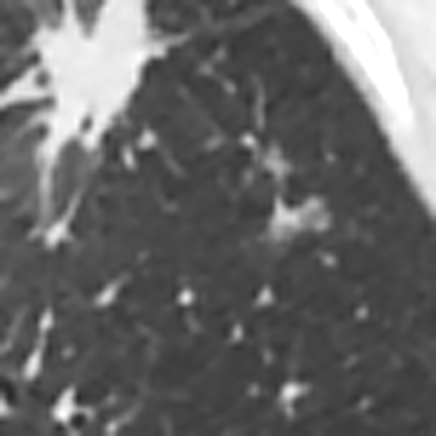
Thoracic CT, magnified axial image, lung window.
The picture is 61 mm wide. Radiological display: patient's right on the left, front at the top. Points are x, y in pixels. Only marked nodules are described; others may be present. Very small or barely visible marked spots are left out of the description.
On this image: This slice shows a nodule of about 5 by 3 mm in the lung. Position: (280, 165).